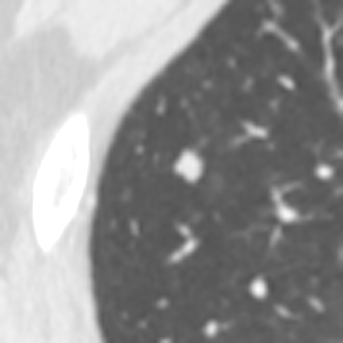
CT of the lungs, axial slice, magnified, lung window (level -600, width 1600 HU).
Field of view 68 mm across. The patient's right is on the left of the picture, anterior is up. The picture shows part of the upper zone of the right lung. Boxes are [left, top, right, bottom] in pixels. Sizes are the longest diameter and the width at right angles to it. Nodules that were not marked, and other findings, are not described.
There is a lung nodule in the upper zone of the right lung, surrounded by aerated lung, measuring about 4 mm. Position: [181, 156, 196, 175].